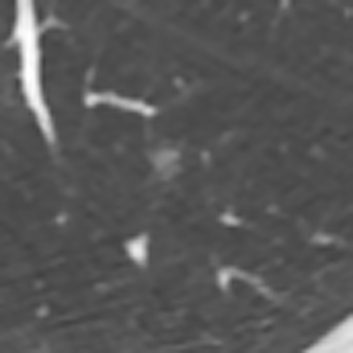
Thoracic CT, magnified axial image, lung window (level -600, width 1600 HU).
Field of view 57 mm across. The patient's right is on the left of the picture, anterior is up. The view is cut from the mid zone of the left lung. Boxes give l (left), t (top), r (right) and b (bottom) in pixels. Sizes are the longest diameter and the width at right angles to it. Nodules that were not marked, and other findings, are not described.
Description: There is a nodule in the mid zone of the left lung, measuring about 0.4 x 0.3 cm. Location on the image: l=152, t=148, r=175, b=167.